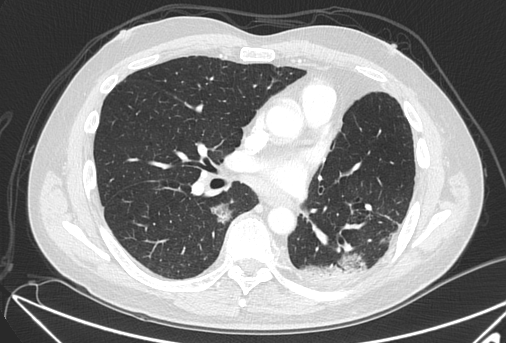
Chest CT with intravenous contrast, whole-chest slice followed by magnified views.
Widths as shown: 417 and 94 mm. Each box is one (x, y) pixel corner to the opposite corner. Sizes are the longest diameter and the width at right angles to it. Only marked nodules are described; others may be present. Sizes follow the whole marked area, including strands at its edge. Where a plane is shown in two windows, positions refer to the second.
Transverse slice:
An irregular nodule is seen in the mid zone of the right lung; it measures about 2.0 x 1.7 cm on this slice. Its bounding box is (211, 203) to (232, 222).
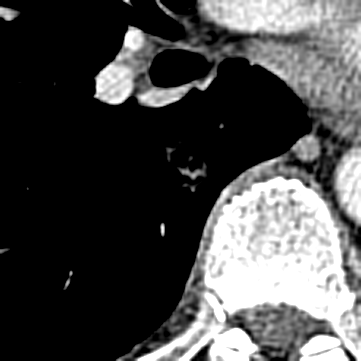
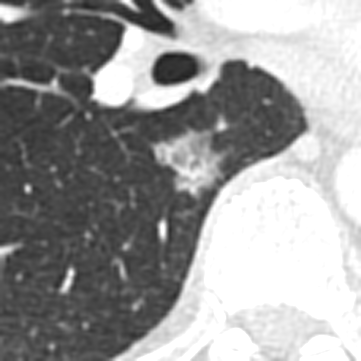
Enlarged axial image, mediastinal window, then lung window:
About 2.0 x 1.7 cm here. Position: (155, 130) to (224, 192).
Conclusion: Nodule in the right mid lung, up to 2.0 cm on these images.